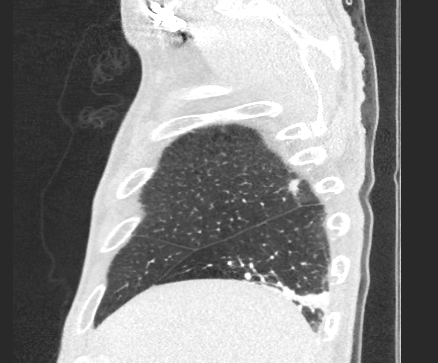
Thoracic CT, sagittal reformat, lung window.
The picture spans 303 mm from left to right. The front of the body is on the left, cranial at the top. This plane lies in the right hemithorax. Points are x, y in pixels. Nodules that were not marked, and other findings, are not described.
FINDINGS: There is a solid lung nodule in the right lung, posteriorly, measuring about 10 by 9 mm. It is of uniform soft-tissue density and hides the vessels within it. It lies at (293, 186).
IMPRESSION: 10 mm solid lung nodule in the right lung.